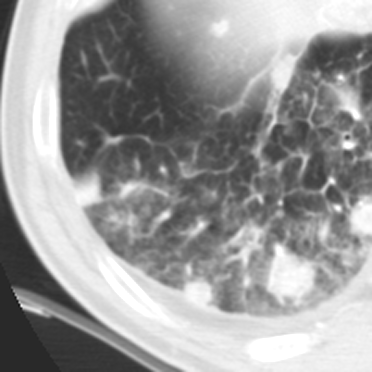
CT of the chest, targeted axial slice, lung window (level -550, width 1400 HU).
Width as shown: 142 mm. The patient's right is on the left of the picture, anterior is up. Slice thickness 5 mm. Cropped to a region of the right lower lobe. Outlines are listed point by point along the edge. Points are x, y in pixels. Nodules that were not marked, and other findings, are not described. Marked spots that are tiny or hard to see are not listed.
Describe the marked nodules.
At least three nodules are seen on this slice. (1) Solid nodule, 1.4 x 1.2 cm, in the right lower lobe, outline (96, 170) (76, 180) (76, 187) (83, 203) (95, 203) (101, 200) (104, 176) (99, 176). (2) 1.2 x 0.8 cm nodule in the right lung, against the costal pleura, outline (214, 294) (214, 288) (208, 280) (192, 281) (185, 286) (193, 295) (203, 299) (209, 299). (3) 2.3 x 2.0 cm solid nodule in the right lung, outline (277, 244) (270, 264) (267, 290) (272, 295) (284, 299) (300, 299) (310, 295) (315, 284) (315, 268).